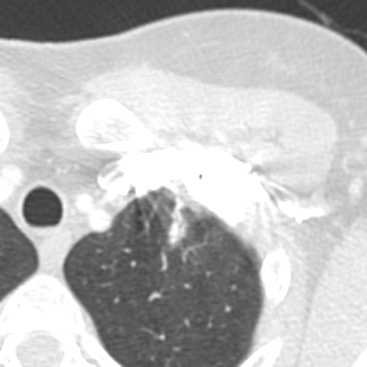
Thoracic CT, series of seven magnified axial images, cranial to caudal, lung window.
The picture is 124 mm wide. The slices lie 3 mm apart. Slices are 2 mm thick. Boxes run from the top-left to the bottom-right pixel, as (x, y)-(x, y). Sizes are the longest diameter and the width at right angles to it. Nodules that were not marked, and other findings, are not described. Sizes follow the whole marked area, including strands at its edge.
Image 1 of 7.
Nodule in the lung, about 12 x 7 mm. Location on the image: (168, 210)-(188, 246).
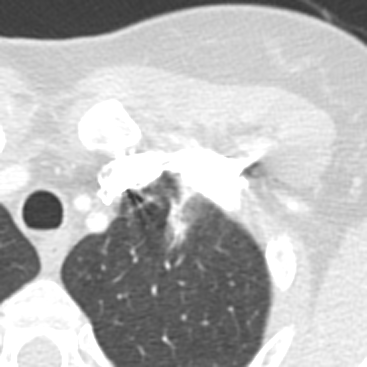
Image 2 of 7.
About 18 x 8 mm here. Position: (166, 199)-(189, 252).
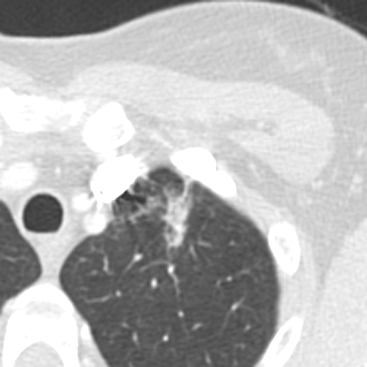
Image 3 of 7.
It measures about 21 x 17 mm on this slice. It lies within (144, 187)-(194, 248).
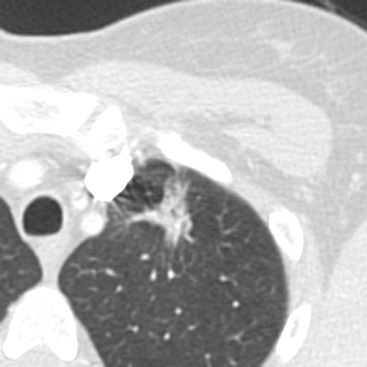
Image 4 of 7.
At this level it is about 26 x 23 mm. Position: (125, 178)-(194, 248).
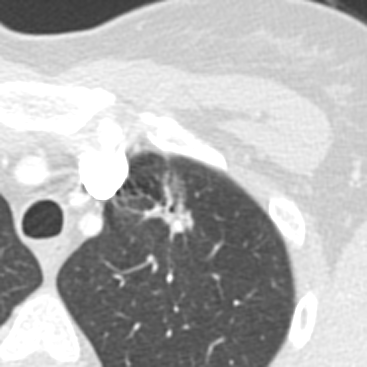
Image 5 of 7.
About 21 x 17 mm here. Its bounding box is (144, 173)-(194, 234).
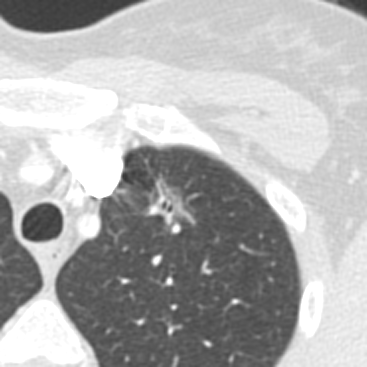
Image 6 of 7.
The nodule measures about 19 x 13 mm here. Position: (150, 180)-(193, 222).
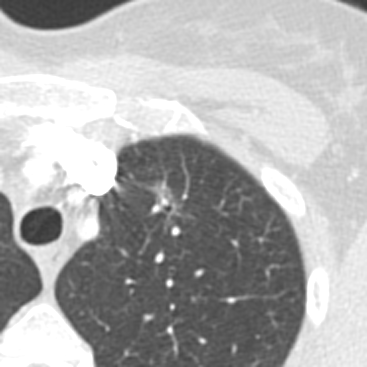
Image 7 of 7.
At this level it is about 11 x 7 mm. Position: (149, 183)-(177, 208).
IMPRESSION: Nodule in the lung, up to 26 mm on these images.